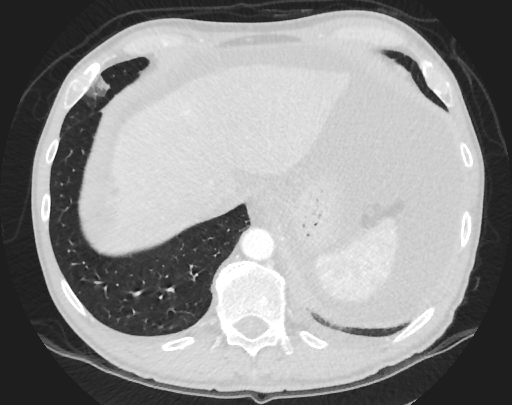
CT of the chest, axial slice, lung window settings.
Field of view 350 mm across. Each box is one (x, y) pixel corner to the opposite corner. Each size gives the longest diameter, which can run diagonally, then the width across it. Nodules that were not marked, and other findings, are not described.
Findings: A nodule is seen in the lower zone of the right lung, anteriorly; it measures about 13 by 10 mm on this slice. Location on the image: (91, 76) to (110, 90).